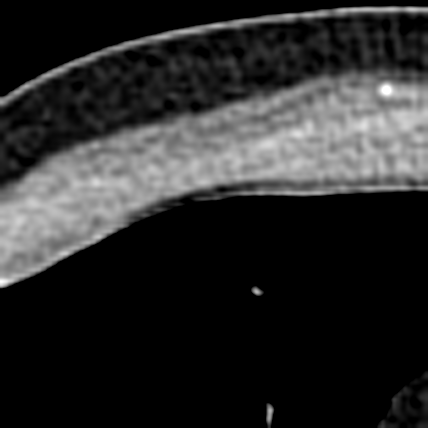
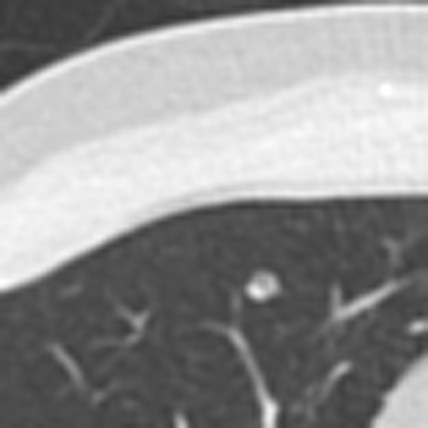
CT of the lungs, multiplanar views of a lung nodule.
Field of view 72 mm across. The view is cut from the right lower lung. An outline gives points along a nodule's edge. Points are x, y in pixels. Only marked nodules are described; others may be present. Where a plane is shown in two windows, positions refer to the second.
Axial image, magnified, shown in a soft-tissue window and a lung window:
This slice shows a lung nodule of about 6 x 4 mm in the right lower lung. Its edge follows 276,275 259,276 247,294 252,304 265,306 278,294.
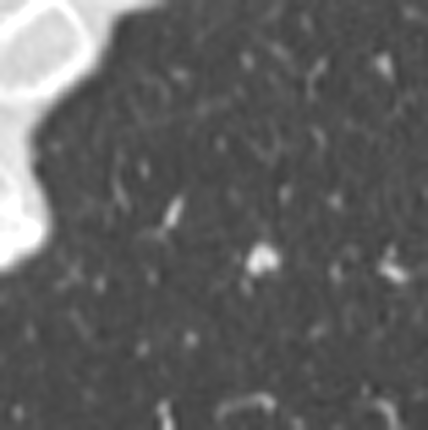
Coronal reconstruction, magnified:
A lung nodule is seen in the lower zone of the right lung; it measures about 6 x 4 mm on this plane. Its edge follows 264,239 253,255 256,273 278,263 277,252.
Summary: Lung nodule in the right lower zone. It has a volume of about 85 mm³ and a craniocaudal extent of 6 mm.